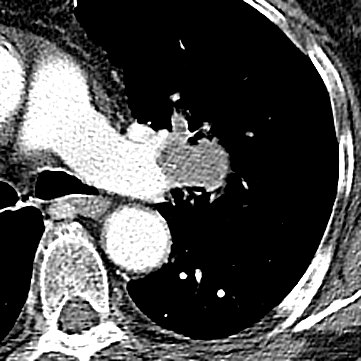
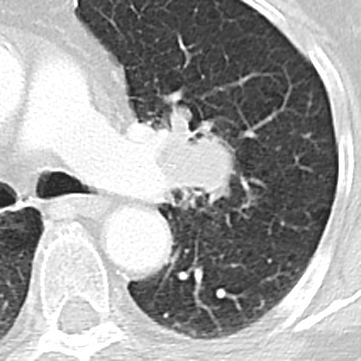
CT of the chest, enlarged transverse slice, mediastinal window, then lung window.
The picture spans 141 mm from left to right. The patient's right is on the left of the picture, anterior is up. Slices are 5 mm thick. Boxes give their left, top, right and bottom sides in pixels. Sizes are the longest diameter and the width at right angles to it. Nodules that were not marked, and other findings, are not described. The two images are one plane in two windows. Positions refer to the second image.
On this image: This slice shows a solid mass of about 36 x 30 mm in the lung. On the soft-tissue window it remains visible, about 70 HU. It lies within left=158, top=117, right=235, bottom=201.
Impression: 36 mm solid mass in the lung.